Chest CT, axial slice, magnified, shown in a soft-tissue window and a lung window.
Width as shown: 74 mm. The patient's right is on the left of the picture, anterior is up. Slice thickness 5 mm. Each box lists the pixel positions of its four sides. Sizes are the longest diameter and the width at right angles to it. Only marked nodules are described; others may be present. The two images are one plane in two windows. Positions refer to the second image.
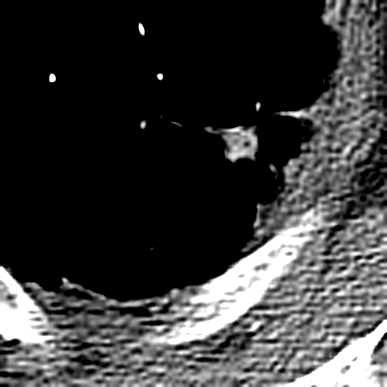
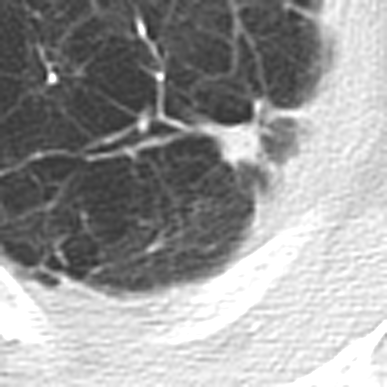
On this image: This slice shows a solid nodule of about 10 x 9 mm in the lung, peripheral. Location on the image: left=219, top=124, right=266, bottom=167.
Impression: Solid nodule in the lung, 10 mm.